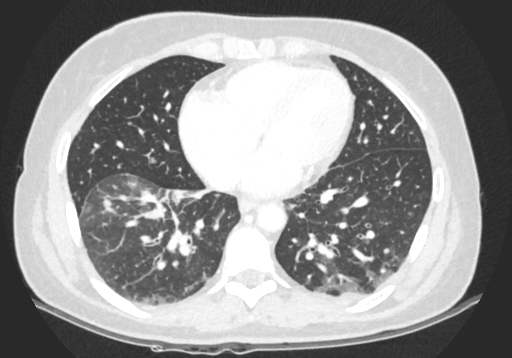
CT of the chest, transverse slice through the lower lungs, lung window.
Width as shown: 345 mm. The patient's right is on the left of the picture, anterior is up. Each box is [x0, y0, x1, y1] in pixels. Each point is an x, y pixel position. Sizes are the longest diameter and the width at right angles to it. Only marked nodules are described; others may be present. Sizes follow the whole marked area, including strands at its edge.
On this image: This slice shows at least seven nodules. (1) 6 mm nodule in the right lower zone, surrounded by aerated lung, within [104, 199, 111, 208]. (2) 24 x 16 mm cluster of touching nodules or irregular nodule in the lower zone of the right lung, within [138, 190, 166, 219]. (3) Nodule, 5 mm, in the right lower zone, surrounded by aerated lung, within [151, 157, 157, 164]. (4) Nodule, 6 mm, in the right lower zone, posterior, surrounded by aerated lung, within [173, 260, 179, 268]. (5) Nodule, 6 mm, in the right lower zone, surrounded by aerated lung, within [193, 228, 200, 236]. (6) 4 mm nodule in the left lower lung, posteriorly, abutting the pleura, at (383, 270). (7) 5 mm nodule in the lower zone of the left lung, posterior, at (386, 251).
Impression: Multiple pulmonary nodules in both lungs, up to 24 mm here.